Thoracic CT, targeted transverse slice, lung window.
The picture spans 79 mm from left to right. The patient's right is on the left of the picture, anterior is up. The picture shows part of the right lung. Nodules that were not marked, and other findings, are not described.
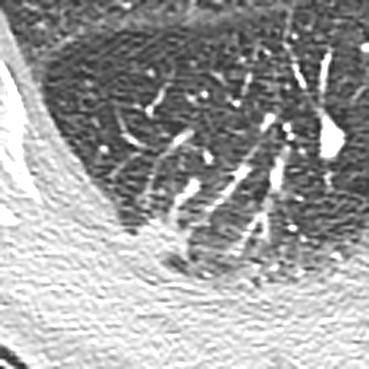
There is a solid nodule in the right lung, measuring about 1.1 x 0.8 cm.